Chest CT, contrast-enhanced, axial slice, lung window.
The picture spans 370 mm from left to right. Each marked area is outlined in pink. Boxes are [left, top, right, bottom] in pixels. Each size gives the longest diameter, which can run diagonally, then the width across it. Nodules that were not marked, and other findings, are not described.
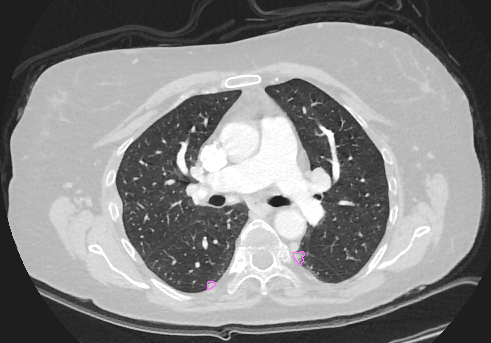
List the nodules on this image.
Two nodules are seen on this slice. (1) 6 by 4 mm nodule in the right mid lung, posteriorly, within [208, 282, 214, 288]. (2) 9 mm solid nodule in the left mid lung, posteriorly, within [294, 252, 303, 263].